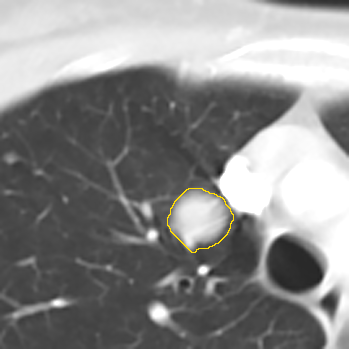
CT of the lungs, axial slice, magnified, lung window.
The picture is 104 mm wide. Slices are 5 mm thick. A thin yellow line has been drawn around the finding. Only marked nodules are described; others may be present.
- Findings: This slice shows a round solid nodule of about 19 by 18 mm in the lung, abutting the mediastinal or hilar structures.
- Appearance: It is dense throughout, with no ground-glass part.
- Impression: Solid nodule in the lung, 19 mm.